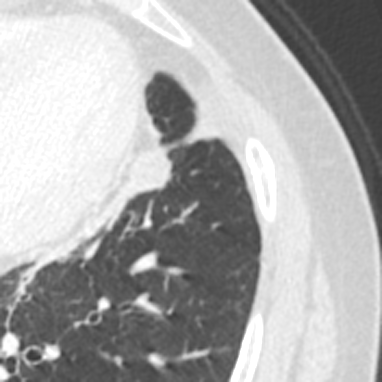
CT of the chest, targeted axial image, lung window.
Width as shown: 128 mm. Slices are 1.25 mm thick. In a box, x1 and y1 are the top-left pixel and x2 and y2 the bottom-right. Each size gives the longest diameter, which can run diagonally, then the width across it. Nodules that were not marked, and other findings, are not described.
Description: Solid lesion in the lung, about 22 x 14 mm. Position: x1=122 y1=143 x2=173 y2=196.